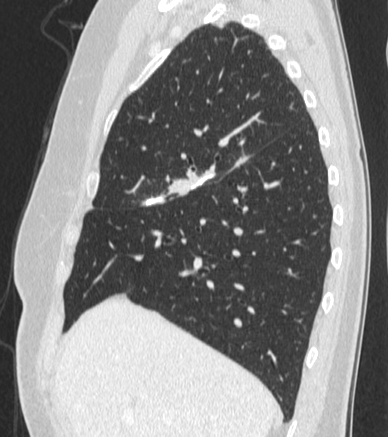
CT of the lungs, sagittal reformatted image, lung window.
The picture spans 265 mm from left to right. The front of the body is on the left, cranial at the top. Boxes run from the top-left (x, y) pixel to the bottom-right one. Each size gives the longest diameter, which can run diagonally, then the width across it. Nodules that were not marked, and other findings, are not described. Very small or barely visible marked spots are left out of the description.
- Findings: This plane shows a solid nodule of about 1.2 x 0.6 cm in the mid zone.
- Position: Its bounding box is (235, 156) to (248, 167).
- Impression: Mid lung: solid nodule, 1.2 cm.